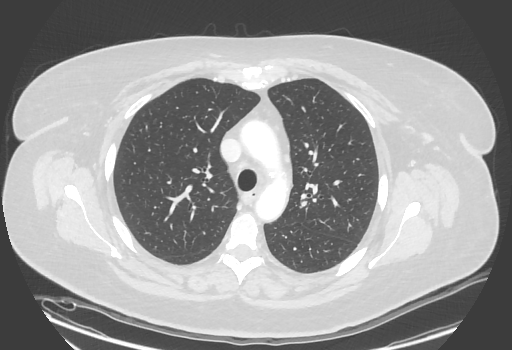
Thoracic CT, whole-chest slice followed by magnified views.
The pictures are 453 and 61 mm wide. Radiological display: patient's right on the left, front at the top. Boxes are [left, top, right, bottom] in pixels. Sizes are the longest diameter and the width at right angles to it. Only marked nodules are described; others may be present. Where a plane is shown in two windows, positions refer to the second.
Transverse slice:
There is a solid lesion in the left upper lobe, measuring about 9 x 5 mm. Location on the image: [299, 201, 307, 208].
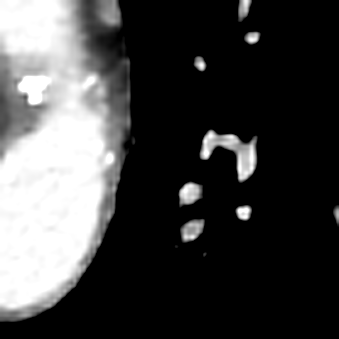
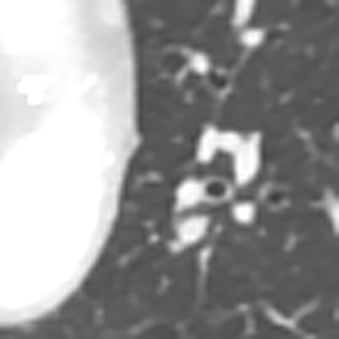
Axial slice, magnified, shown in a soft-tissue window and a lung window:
Solid lesion in the left upper lobe, about 9 x 5 mm. Its bounding box is [167, 216, 210, 254].
Conclusion: Solid lesion in the left upper lobe, up to 9 mm on these images.